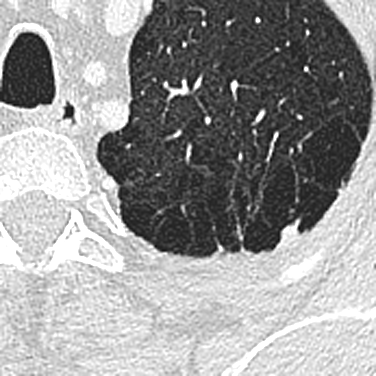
Chest CT, five magnified axial slices from top to bottom, lung window settings.
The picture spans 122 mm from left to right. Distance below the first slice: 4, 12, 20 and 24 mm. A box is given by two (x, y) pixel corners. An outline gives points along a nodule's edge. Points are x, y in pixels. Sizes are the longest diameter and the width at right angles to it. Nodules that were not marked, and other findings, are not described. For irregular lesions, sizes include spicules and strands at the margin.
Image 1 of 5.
There is a solid nodule in the lung, measuring about 10 x 4 mm. Location on the image: (280, 220)-(301, 244).
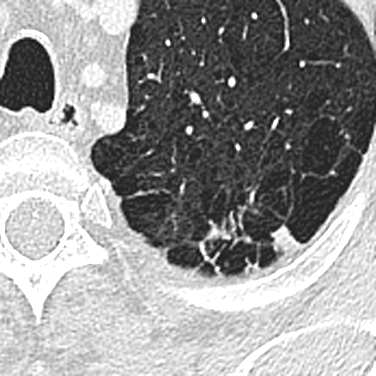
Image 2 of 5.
A solid nodule is seen in the lung; it measures about 12 x 10 mm on this slice. Its bounding box is (272, 226)-(302, 261).
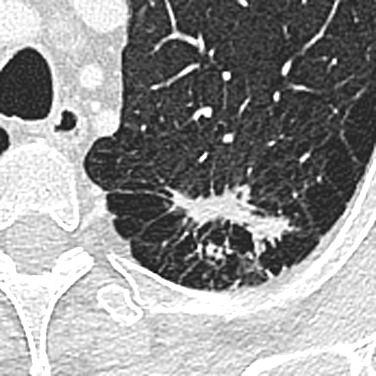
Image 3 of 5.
A solid mass is seen in the lung, close to the pleura; it measures about 40 x 17 mm on this slice. It is dense throughout, with no ground-glass part. Its outline runs through (174, 194) (174, 203) (201, 225) (248, 223) (257, 255) (264, 251) (265, 239) (275, 244) (290, 231) (284, 217) (252, 217) (242, 211) (228, 190) (205, 200).
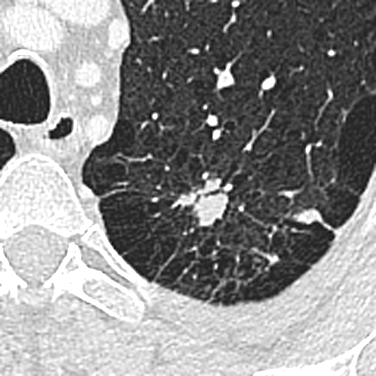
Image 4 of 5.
Two nodules are seen on this slice. (1) 16 x 16 mm solid nodule, within (178, 180)-(227, 227). (2) 10 x 5 mm solid nodule, within (294, 211)-(323, 225).
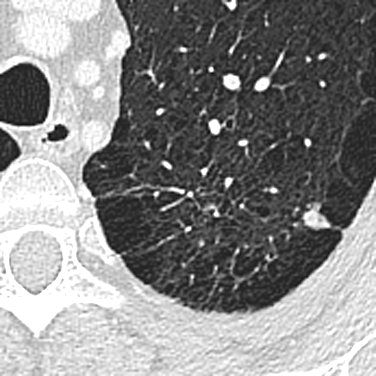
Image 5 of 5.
A solid nodule is seen in the lung; it measures about 9 x 6 mm on this slice. It lies within (304, 211)-(328, 229).
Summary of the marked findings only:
These slices show multiple lesions.